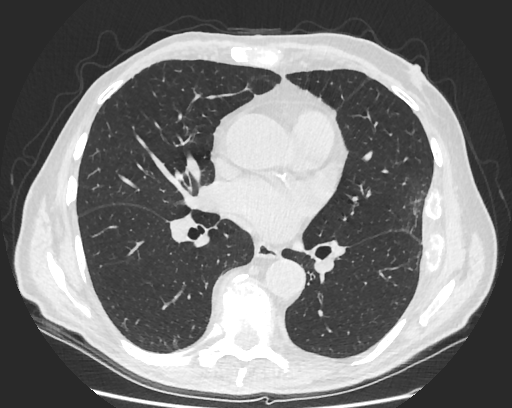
Chest CT without contrast, three axial slices from top to bottom, lung window.
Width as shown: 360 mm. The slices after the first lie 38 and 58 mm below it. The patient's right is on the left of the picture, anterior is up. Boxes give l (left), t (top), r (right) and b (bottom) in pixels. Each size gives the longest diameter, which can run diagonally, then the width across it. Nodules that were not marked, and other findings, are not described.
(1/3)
No nodule is recorded at this level.
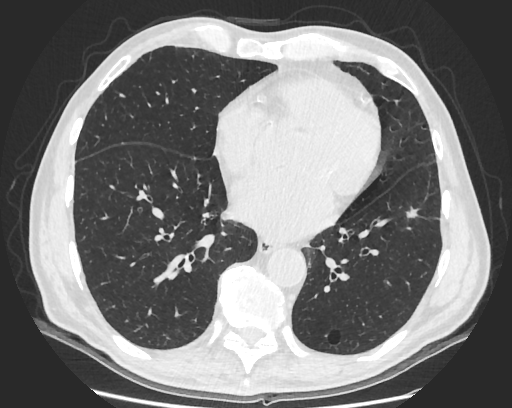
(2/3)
This slice shows a solid nodule of about 11 by 9 mm in the lower zone of the left lung. It lies within l=406, t=206, r=419, b=218.
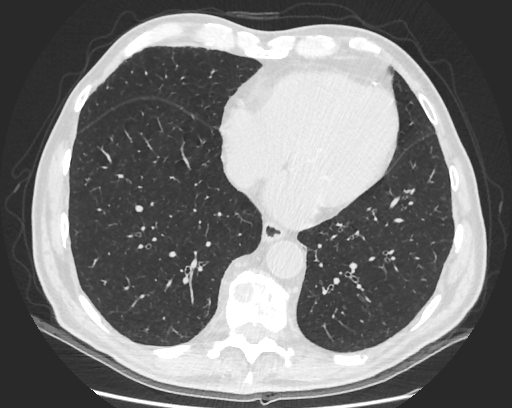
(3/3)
No nodule is marked on this slice.
Summary: Nodule in the left lower lung, up to 11 mm on these images.